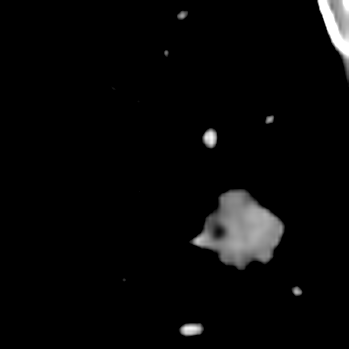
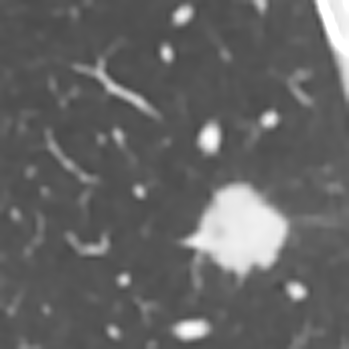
Thoracic CT, multiplanar views of a pulmonary nodule.
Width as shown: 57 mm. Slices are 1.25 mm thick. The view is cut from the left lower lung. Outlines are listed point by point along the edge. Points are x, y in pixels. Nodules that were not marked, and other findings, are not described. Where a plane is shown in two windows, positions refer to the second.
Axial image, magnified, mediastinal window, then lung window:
There is a solid pulmonary nodule in the left lower zone, measuring about 14 by 13 mm. It is dense throughout, with no ground-glass part. On the soft-tissue window it remains visible, about 50 HU. Outline: 237,191 207,221 199,252 226,267 260,267 270,258 283,225 264,210 253,191.
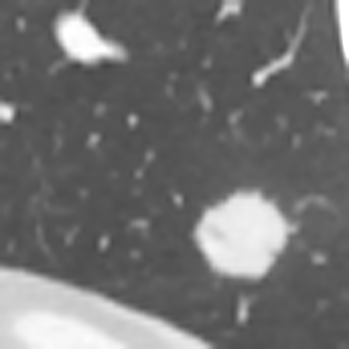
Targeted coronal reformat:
This plane shows a solid pulmonary nodule of about 14 by 13 mm in the left lower zone. Its outline runs through 234,196 215,210 205,242 215,260 236,273 261,274 282,241 282,217 264,196.
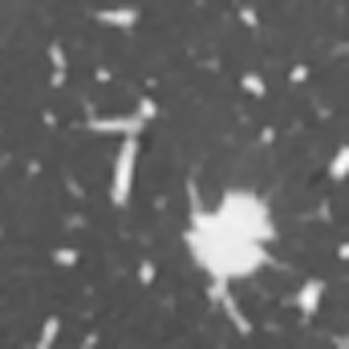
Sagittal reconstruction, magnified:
There is a solid pulmonary nodule in the left lower lung, measuring about 14 by 12 mm. Outline: 251,196 225,196 192,230 196,249 213,274 237,275 259,259 267,212.
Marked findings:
Solid pulmonary nodule in the lower zone of the left lung. It has a volume of about 1 mL and a craniocaudal extent of 13 mm.